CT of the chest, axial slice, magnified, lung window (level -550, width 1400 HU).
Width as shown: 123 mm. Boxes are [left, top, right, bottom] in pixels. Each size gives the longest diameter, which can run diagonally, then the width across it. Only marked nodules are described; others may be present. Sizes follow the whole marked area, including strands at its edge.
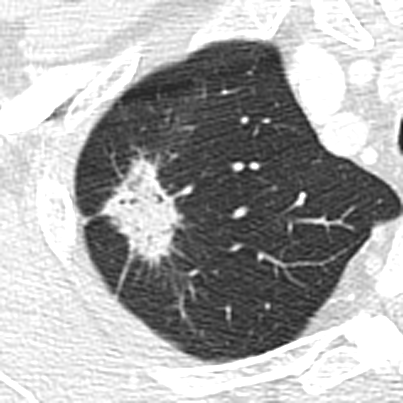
FINDINGS: There is a solid mass in the lung, measuring about 40 by 28 mm. It lies within [106, 151, 193, 281].
Impression: 40 mm solid mass in the lung.